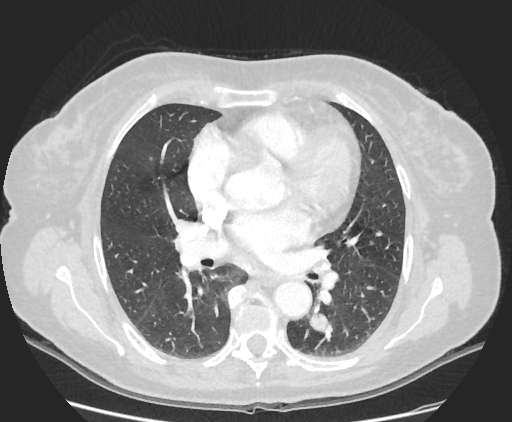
Thoracic CT, contrast-enhanced, series of six axial images, cranial to caudal, lung window (level -500, width 1500 HU).
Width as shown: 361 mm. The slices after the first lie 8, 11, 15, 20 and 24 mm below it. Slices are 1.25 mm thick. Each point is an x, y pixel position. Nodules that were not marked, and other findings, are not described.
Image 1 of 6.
This slice shows two pulmonary nodules. (1) 15 x 12 mm lung nodule in the mid zone of the left lung, posteriorly, at (319, 322). (2) 3 mm lung nodule in the left mid lung, at (371, 243).
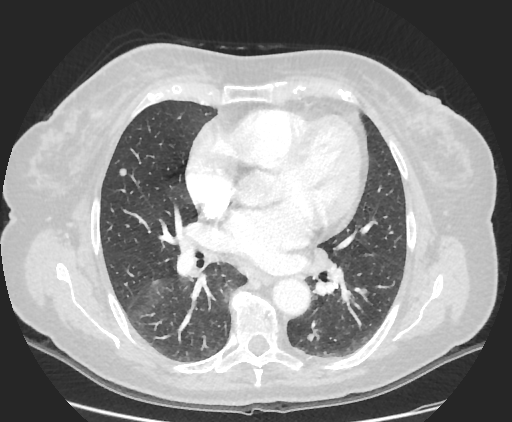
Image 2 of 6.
This slice shows three pulmonary nodules. (1) 6 mm lung nodule in the mid zone of the right lung, anterior, close to the pleura, at (123, 171). (2) Lung nodule, 5 mm, in the left lung, posteriorly, at (310, 337). (3) Lung nodule, 22 x 16 mm, in the left lung, at (321, 263).
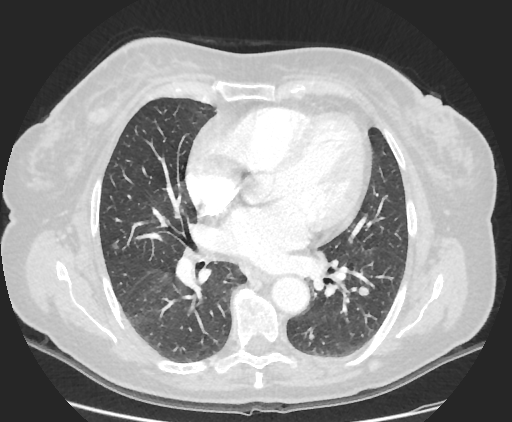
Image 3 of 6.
There are two pulmonary nodules on this slice. (1) 4 mm lung nodule in the left lung, posteriorly, at (311, 336). (2) 8 mm lung nodule in the left lung, posterior, surrounded by aerated lung, at (364, 292).
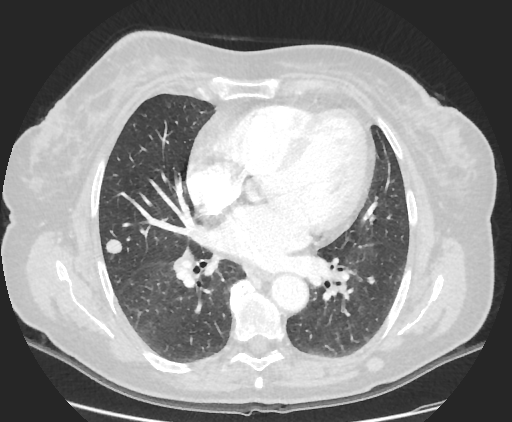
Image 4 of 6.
There are two pulmonary nodules on this slice. (1) 11 x 10 mm lung nodule in the right lung, subpleural, at (114, 246). (2) Lung nodule, 7 x 5 mm, in the left lung, away from the chest wall, at (371, 281).
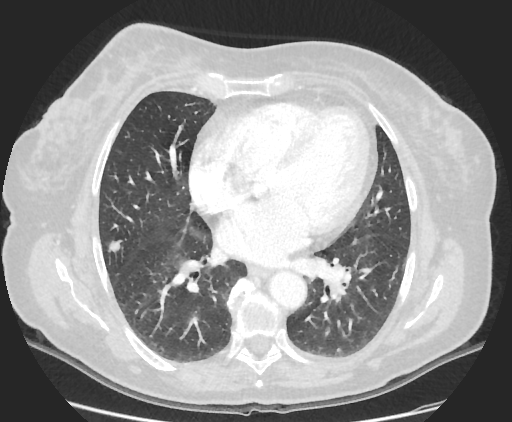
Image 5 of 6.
A lung nodule is seen in the right lung; it measures about 8 mm on this slice. It is larger on the slices above. Location on the image: (114, 247).
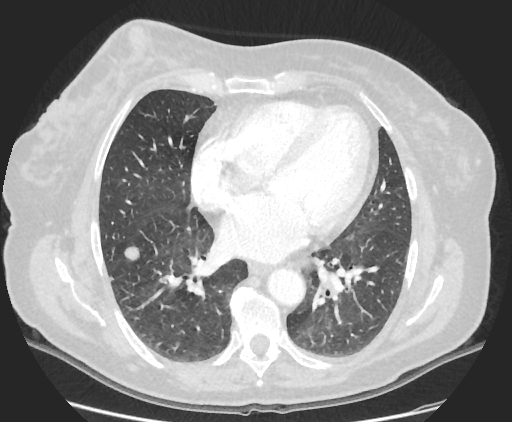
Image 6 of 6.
There are two pulmonary nodules on this slice. (1) Lung nodule, 4 mm, in the right lung, abutting the pleura, at (111, 278). (2) 11 x 10 mm lung nodule in the right lower lung, at (133, 253).
Summary: These slices show multiple nodules in both lungs.